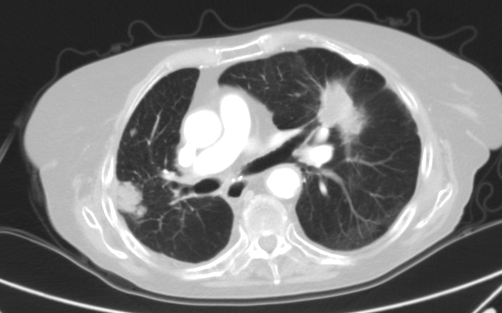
Chest CT, contrast-enhanced, an overview slice, then enlarged views.
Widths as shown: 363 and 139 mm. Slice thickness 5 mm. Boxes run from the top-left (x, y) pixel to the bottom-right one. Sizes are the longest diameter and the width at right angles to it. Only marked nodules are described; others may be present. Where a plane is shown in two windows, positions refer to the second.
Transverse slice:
Three lesions are seen on this slice. (1) 3.0 x 2.0 cm solid lesion in the right lung, posterior, within (118, 181) to (147, 218). (2) 0.7 x 0.4 cm pulmonary nodule in the right lung, peripheral, within (130, 128) to (136, 136). (3) 4.6 x 3.6 cm solid mass in the left lung, within (317, 82) to (366, 145).
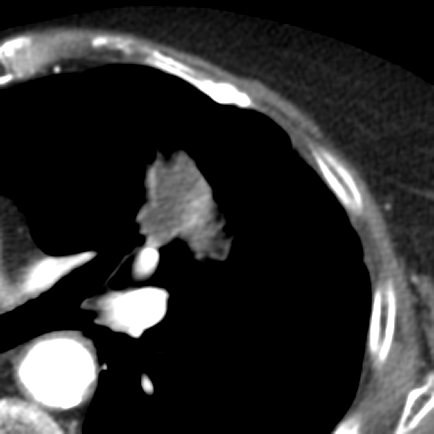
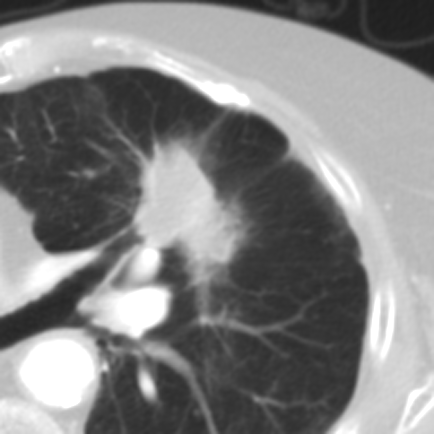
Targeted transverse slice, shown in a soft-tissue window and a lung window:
This slice shows a solid mass of about 4.6 x 3.6 cm in the left lung. It is dense throughout, with no ground-glass part. Location on the image: (133, 145) to (245, 288).
Impression: These slices show multiple lesions in both lungs.